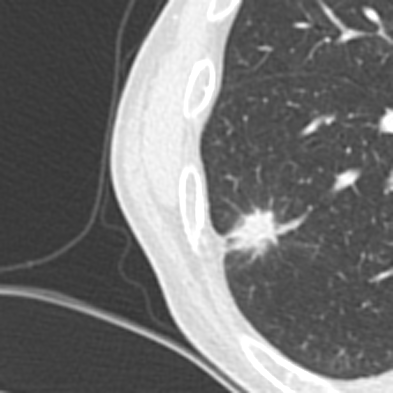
CT of the lungs, axial slice, magnified, lung window settings.
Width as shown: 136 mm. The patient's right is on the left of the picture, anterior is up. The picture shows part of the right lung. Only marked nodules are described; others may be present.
Findings: A solid pulmonary nodule is seen in the right lung; it measures about 20 by 15 mm on this slice.